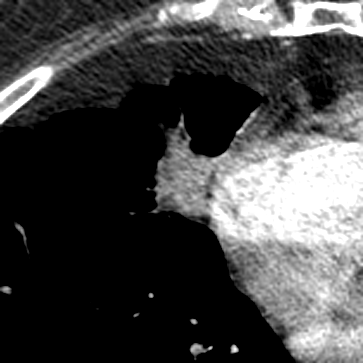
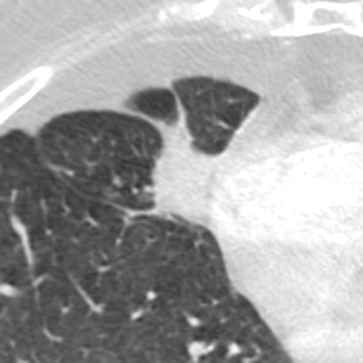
CT of the chest, magnified axial slice, shown in a soft-tissue window and a lung window.
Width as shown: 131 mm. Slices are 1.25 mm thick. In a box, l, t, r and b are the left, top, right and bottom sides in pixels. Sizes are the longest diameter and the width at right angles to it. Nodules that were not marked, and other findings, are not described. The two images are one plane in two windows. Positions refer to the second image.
On this image: This slice shows an irregularly shaped solid mass of about 45 by 28 mm in the lung. It is of uniform soft-tissue density and hides the vessels within it. It is of soft-tissue attenuation, about 40 HU. Location on the image: l=149, t=107, r=220, b=229.
IMPRESSION: 45 mm solid mass in the lung.